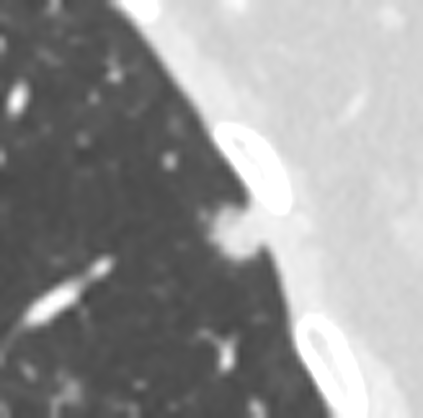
CT of the lungs, coronal reformat, magnified, lung window (level -600, width 1500 HU).
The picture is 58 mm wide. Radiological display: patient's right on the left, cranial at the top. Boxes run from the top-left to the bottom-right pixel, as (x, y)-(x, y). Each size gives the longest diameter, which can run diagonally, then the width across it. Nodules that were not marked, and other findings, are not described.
Findings: This plane shows a solid nodule of about 0.8 x 0.6 cm in the lung. Location on the image: (217, 213)-(267, 263).
IMPRESSION: Solid nodule in the lung, 0.8 cm.